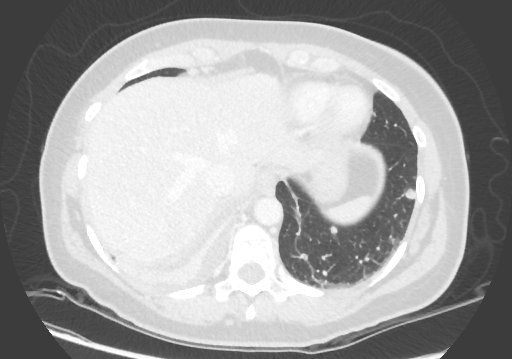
Thoracic CT, contrast-enhanced, seven axial slices from top to bottom, lung window.
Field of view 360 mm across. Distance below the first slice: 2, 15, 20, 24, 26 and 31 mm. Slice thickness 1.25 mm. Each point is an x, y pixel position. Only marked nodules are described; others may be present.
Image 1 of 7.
There are three pulmonary nodules on this slice. (1) 4 mm nodule in the left lung, posterior, at (305, 258). (2) Nodule, 5 mm, in the left lung, at (333, 229). (3) 8 mm solid nodule in the left lung, at (411, 194).
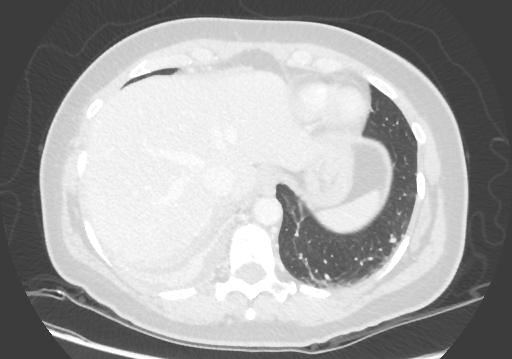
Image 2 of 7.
There is a nodule in the left lung, posteriorly, against the costal pleura, measuring about 6 x 4 mm. Position: (394, 240).
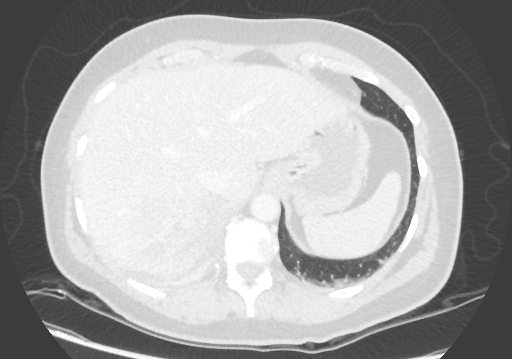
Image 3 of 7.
There are two pulmonary nodules on this slice. (1) Nodule, 13 x 6 mm, in the left lung, posterior, abutting the pleura, at (340, 282). (2) 6 x 4 mm nodule in the left lung, posteriorly, abutting the pleura, at (381, 261).
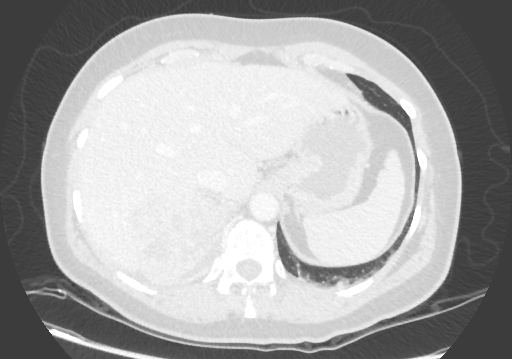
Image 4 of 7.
This slice shows a nodule of about 6 x 4 mm in the left lung, posteriorly. Location on the image: (340, 284).
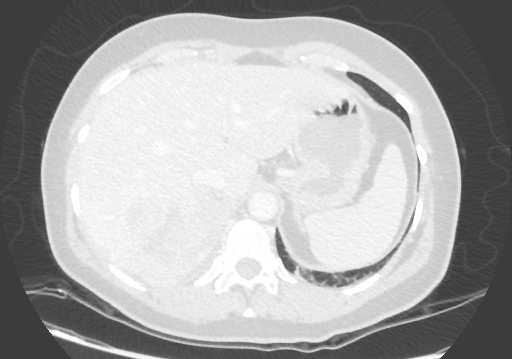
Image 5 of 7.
This slice shows a nodule of about 9 x 5 mm in the left lung. It is larger on the slices below. Location on the image: (297, 271).
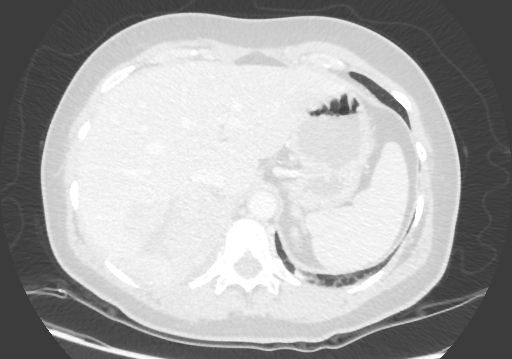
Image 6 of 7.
This slice shows a band-like opacity of about 20 x 6 mm in the left lung. Position: (308, 277).
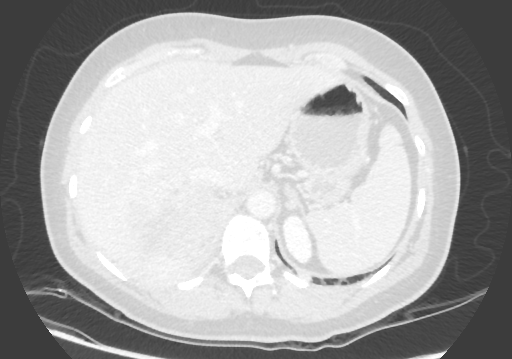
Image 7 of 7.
This slice shows a nodule of about 12 x 5 mm in the left lung. This slice passes near its lower edge. It lies at (304, 276).
IMPRESSION: Multiple pulmonary nodules in the left lung.